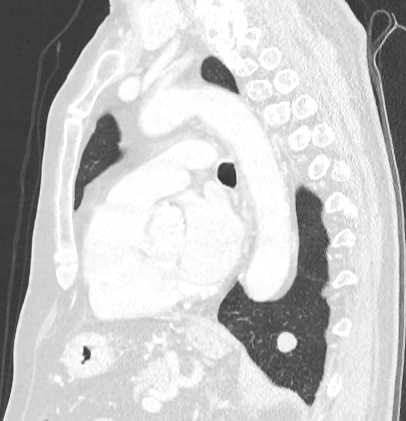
Chest CT with intravenous contrast, sagittal reformatted image, lung window.
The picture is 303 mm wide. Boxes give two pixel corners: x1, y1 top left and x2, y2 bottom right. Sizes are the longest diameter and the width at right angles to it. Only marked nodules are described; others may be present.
Round solid nodule in the basal lung, posterior, about 16 x 15 mm. Its bounding box is x1=278 y1=332 x2=296 y2=351.